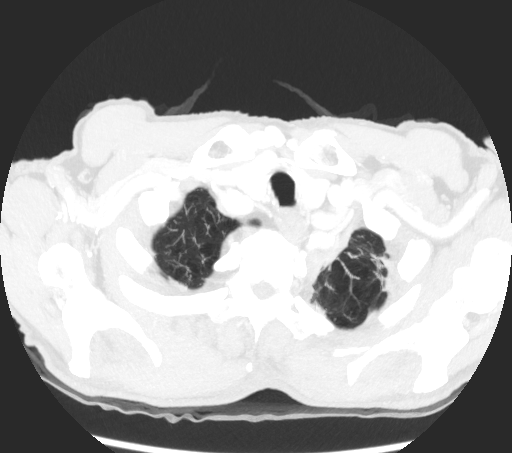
Thoracic CT, contrast-enhanced, axial maximum intensity projection, 9 mm slab, lung window (level -550, width 1400 HU).
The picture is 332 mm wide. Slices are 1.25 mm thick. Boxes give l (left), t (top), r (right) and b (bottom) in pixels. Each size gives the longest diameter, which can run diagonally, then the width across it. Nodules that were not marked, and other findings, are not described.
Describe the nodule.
This projection shows a solid nodule of about 16 by 7 mm in the right upper lobe, posteriorly.
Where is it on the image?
It lies within l=171, t=278, r=191, b=294.